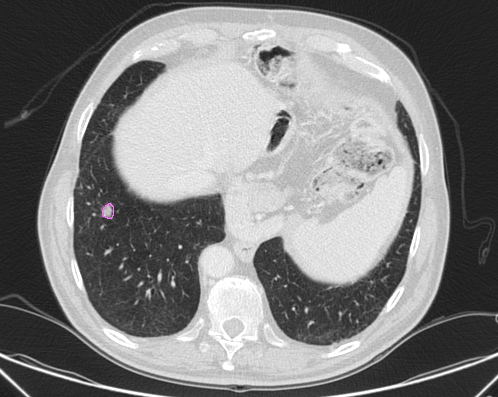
CT of the lungs, contrast-enhanced, axial image, lung window.
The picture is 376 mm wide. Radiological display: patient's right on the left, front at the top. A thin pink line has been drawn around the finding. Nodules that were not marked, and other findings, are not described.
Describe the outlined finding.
Solid nodule in the lower zone of the right lung, about 10 x 8 mm.